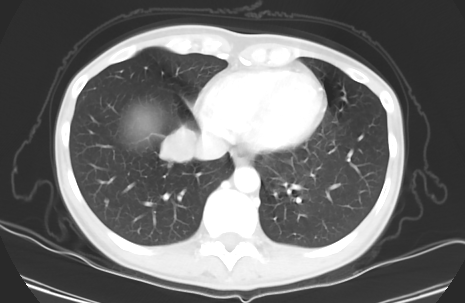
Chest CT, contrast-enhanced, an overview slice, then enlarged views.
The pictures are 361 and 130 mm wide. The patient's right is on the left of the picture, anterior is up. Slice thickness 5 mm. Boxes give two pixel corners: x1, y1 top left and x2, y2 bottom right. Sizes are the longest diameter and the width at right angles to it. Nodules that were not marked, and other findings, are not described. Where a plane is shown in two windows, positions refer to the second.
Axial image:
A solid mass is seen in the right lower lung; it measures about 36 by 29 mm on this slice. Its bounding box is x1=159 y1=124 x2=199 y2=164.
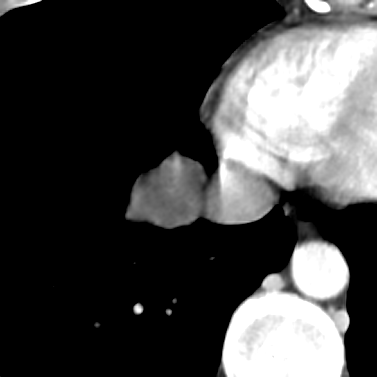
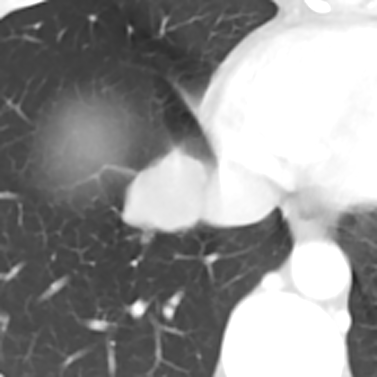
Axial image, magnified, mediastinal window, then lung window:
A solid mass is seen in the right lower zone; it measures about 36 by 29 mm on this slice. Location on the image: x1=122 y1=144 x2=213 y2=236.
Summary: Solid mass in the right lower lung, up to 36 mm on these images.